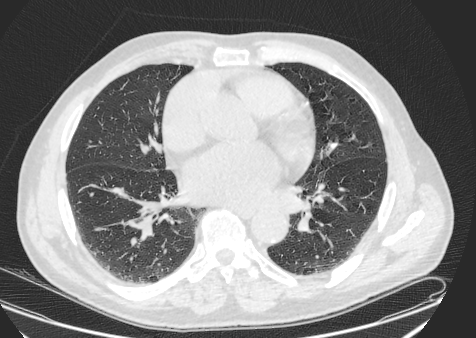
Chest CT, non-contrast, four axial slices from top to bottom, lung window settings.
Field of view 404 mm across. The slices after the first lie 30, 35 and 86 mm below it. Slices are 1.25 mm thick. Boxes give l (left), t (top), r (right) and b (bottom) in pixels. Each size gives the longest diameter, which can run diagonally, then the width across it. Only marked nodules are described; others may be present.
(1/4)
No nodule is marked on this slice.
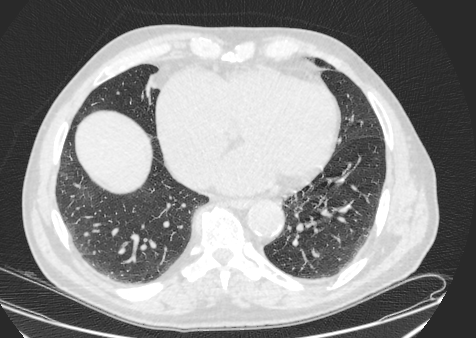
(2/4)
A nodule is seen in the right lung, posteriorly, peripheral; it measures about 6 x 4 mm on this slice. Distance to the pleura is about 9 mm. Location on the image: l=84, t=232, r=90, b=236.
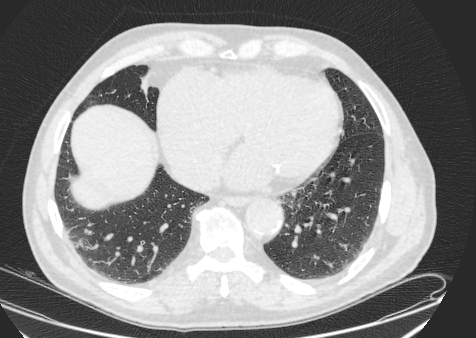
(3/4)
This slice shows a solid nodule of about 10 x 7 mm in the right lung, posterior. It lies within l=76, t=237, r=83, b=248.
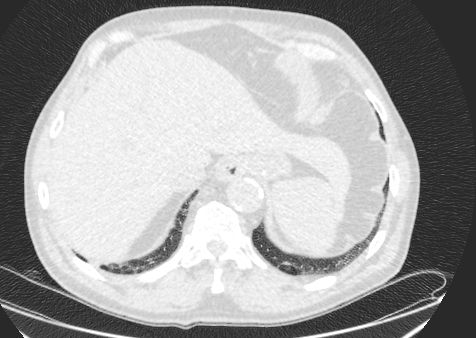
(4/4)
No nodule is recorded at this level.
IMPRESSION: These slices show two nodules in the right lung.